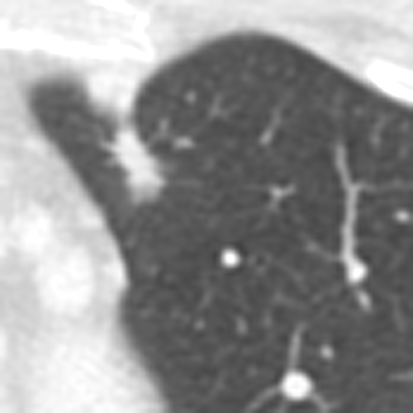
CT of the lungs, enlarged axial image, lung window (level -600, width 1600 HU).
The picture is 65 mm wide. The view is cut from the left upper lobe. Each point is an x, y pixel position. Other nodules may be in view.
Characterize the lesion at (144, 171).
Lesion in the left upper lobe, about 13 by 7 mm.